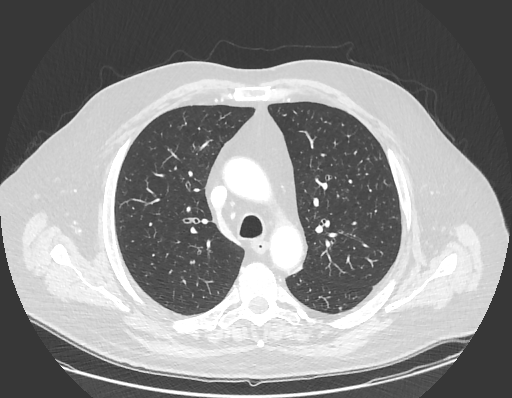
Chest CT, contrast-enhanced, transverse slice at the level of the upper lung zones, lung window (level -600, width 1500 HU).
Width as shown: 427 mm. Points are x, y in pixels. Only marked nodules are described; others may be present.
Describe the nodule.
Nodule in the upper zone of the left lung, posterior, in contact with the chest wall pleura, about 0.4 x 0.3 cm.
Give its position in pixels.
It lies at (340, 308).